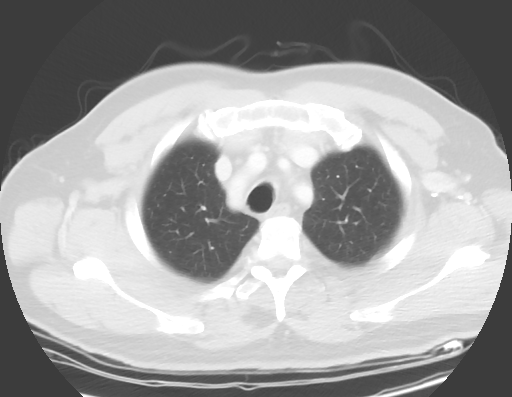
Chest CT with intravenous contrast, series of five axial images, cranial to caudal, lung window.
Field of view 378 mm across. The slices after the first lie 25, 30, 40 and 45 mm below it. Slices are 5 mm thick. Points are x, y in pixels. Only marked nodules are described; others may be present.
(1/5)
No nodule is marked on this slice.
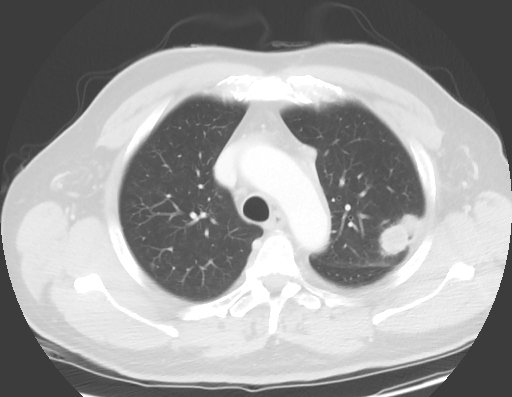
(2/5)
A solid mass is seen in the left lung; it measures about 40 by 22 mm on this slice. It lies at (396, 240).
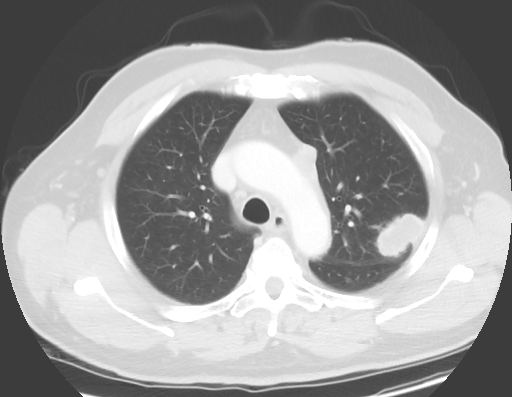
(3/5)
A solid mass is seen in the left lung, abutting the pleura; it measures about 44 by 26 mm on this slice. It is of uniform soft-tissue density and hides the vessels within it. Position: (404, 231).
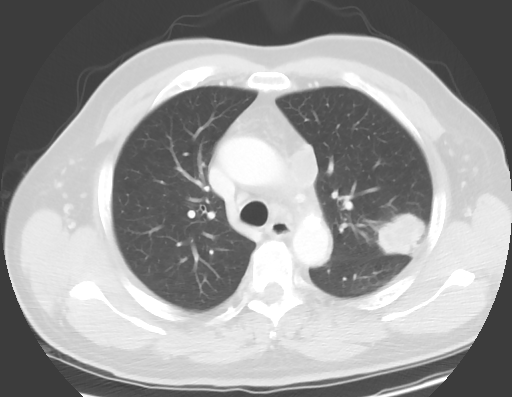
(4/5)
There is a solid mass in the left lung, abutting the pleura, measuring about 38 by 32 mm. It lies at (401, 235).
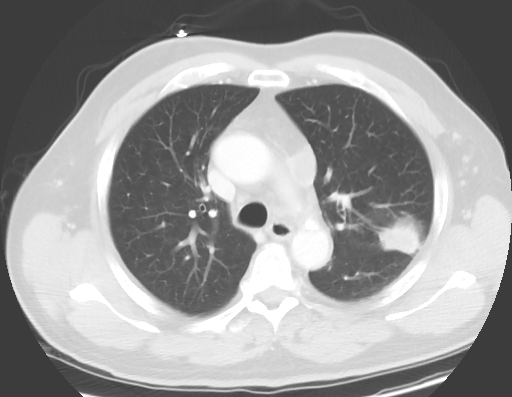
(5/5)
Solid mass in the left lung, in contact with the chest wall pleura, about 36 by 29 mm. Position: (406, 235).
Conclusion: Solid mass in the left lung, up to 44 mm on these images.